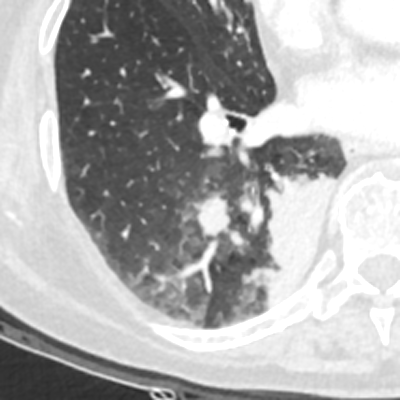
CT of the lungs, transverse slice, magnified, lung window (level -550, width 1400 HU).
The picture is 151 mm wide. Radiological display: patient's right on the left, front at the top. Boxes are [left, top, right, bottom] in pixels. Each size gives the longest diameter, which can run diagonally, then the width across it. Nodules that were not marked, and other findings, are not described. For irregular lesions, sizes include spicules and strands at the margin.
Description: Irregular mass or group of merging nodules in the lung, about 56 by 28 mm. Its bounding box is [251, 174, 341, 309].